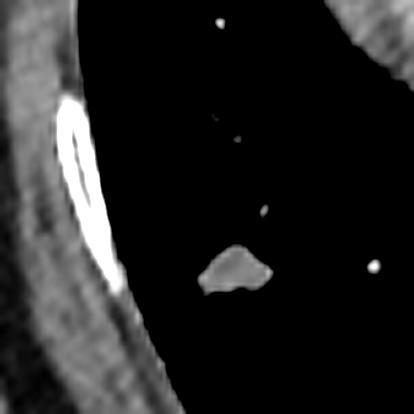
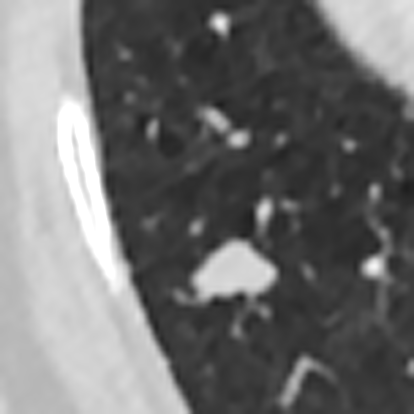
Chest CT, multiplanar views of a nodule.
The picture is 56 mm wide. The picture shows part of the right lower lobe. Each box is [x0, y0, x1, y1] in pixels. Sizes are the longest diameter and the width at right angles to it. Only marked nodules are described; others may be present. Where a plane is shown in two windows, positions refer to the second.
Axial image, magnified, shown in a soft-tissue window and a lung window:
Solid nodule in the right lower lobe, peripheral, about 10 x 6 mm. It is of uniform soft-tissue density and hides the vessels within it. Location on the image: [202, 251, 276, 293].
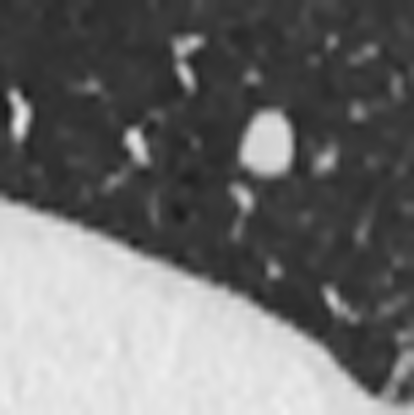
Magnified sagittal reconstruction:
It measures about 9 x 6 mm on this plane. It lies within [251, 111, 292, 174].
Conclusion: Solid nodule in the right lower lobe. It is 10 x 6 mm at its widest and spans 9 mm craniocaudally.